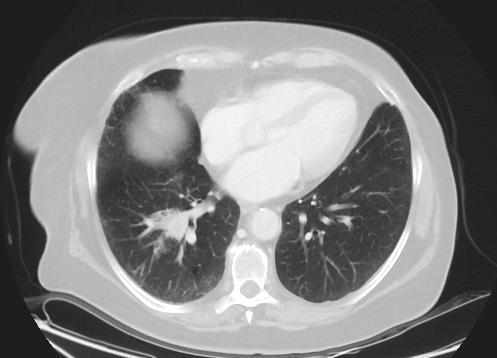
Chest CT, axial slice, lung window (level -450, width 1500 HU).
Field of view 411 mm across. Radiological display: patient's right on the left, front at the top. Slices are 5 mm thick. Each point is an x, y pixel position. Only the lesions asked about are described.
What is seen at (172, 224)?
Solid mass in the right lung, about 3.2 x 2.4 cm.